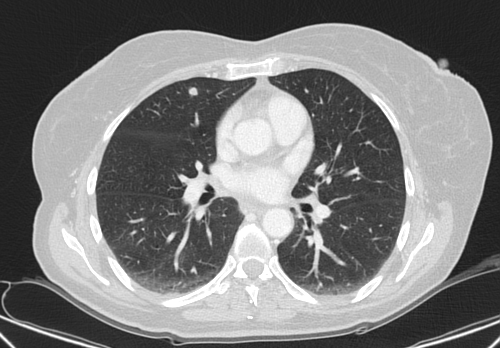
CT of the chest, axial slice, lung window settings.
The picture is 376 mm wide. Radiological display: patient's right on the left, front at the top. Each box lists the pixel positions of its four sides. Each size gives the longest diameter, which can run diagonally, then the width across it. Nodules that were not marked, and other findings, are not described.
Nodule in the right lung, anterior, peripheral, about 7 mm. It lies within left=189, top=88, right=197, bottom=95.